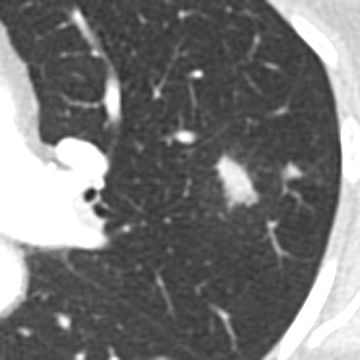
Chest CT, enlarged transverse slice, lung window (level -550, width 1400 HU).
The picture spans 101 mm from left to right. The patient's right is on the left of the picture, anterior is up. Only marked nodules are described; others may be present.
Description: There is a solid nodule in the lung, measuring about 16 x 10 mm.